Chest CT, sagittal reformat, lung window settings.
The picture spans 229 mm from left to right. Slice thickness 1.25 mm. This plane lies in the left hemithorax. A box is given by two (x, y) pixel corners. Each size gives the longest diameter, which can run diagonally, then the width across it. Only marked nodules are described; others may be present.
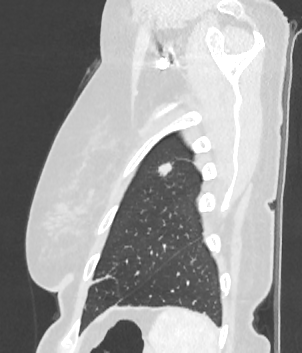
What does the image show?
A solid nodule is seen in the left mid zone; it measures about 12 by 10 mm on this plane.
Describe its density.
It is dense throughout, with no ground-glass part.
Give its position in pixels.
Location on the image: (159, 163)-(171, 175).